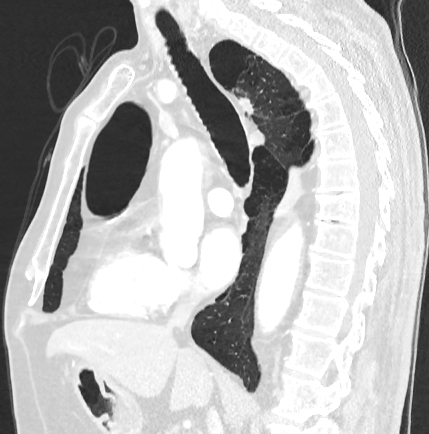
CT of the lungs with intravenous contrast, sagittal reconstruction, lung window (level -550, width 1400 HU).
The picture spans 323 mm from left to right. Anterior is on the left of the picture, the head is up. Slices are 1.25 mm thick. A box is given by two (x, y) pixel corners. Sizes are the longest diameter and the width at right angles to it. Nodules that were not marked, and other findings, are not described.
There is a solid pulmonary nodule, measuring about 15 x 9 mm. Position: (239, 98)-(253, 113).